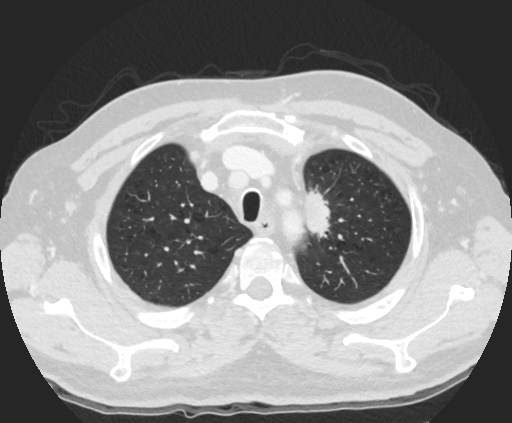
Thoracic CT, contrast-enhanced, axial image, lung window.
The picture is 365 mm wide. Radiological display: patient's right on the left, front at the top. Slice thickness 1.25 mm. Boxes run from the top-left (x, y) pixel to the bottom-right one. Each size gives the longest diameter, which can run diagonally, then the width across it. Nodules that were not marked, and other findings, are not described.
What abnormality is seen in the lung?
Solid lung mass in the left upper lung, against the mediastinum or hilum, about 3.2 x 1.7 cm.
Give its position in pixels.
It lies within (305, 192) to (328, 236).